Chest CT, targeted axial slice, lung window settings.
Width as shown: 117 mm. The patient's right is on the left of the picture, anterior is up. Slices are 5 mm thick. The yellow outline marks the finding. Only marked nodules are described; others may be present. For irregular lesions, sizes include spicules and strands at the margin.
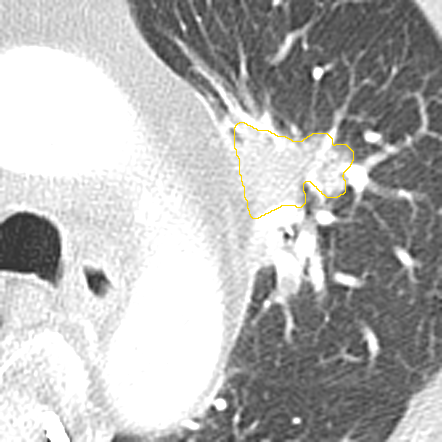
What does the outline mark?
Solid mass in the lung, about 3.3 x 2.9 cm.